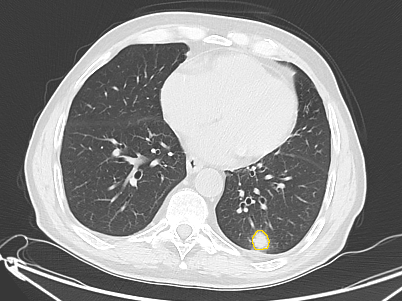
Thoracic CT, axial slice at the level of the lower lung zones, lung window.
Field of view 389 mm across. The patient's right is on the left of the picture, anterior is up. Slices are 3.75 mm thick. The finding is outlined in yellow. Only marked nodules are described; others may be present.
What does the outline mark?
There is a solid nodule in the left lower lobe, posteriorly, measuring about 18 by 15 mm.